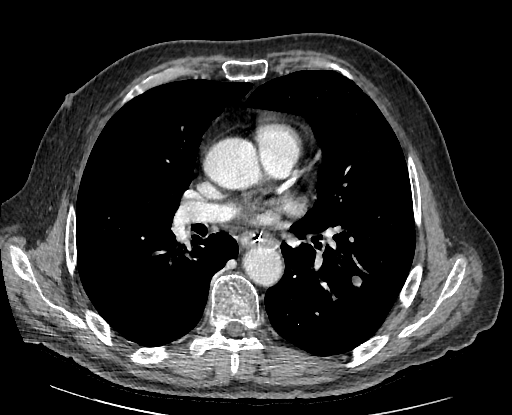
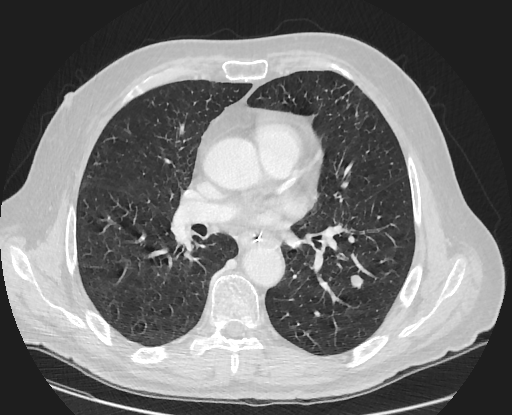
Chest CT, axial image, shown in a soft-tissue window and a lung window.
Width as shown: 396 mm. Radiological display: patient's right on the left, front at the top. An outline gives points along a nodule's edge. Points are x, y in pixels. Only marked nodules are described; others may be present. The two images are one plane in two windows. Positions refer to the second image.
Solid pulmonary nodule in the left lung, posterior, surrounded by aerated lung, about 1.3 x 1.2 cm. Its edge follows 350,276 351,287 360,289 364,282 363,278 359,275.